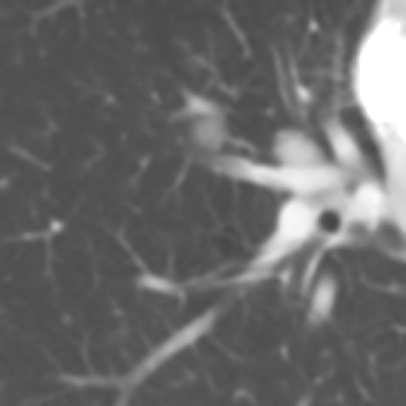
CT of the lungs, targeted axial slice, lung window.
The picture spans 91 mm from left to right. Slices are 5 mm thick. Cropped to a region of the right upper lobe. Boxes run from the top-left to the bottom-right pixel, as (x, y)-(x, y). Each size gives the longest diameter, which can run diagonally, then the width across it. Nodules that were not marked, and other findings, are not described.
{"findings": "This slice shows two pulmonary nodules. (1) Pulmonary nodule, 0.8 x 0.8 cm, in the right upper lobe, within (193, 120)-(226, 150). (2) 1.2 x 0.8 cm pulmonary nodule in the right lung, within (275, 131)-(326, 168).", "impression": "Multiple pulmonary nodules, up to 1.2 cm here."}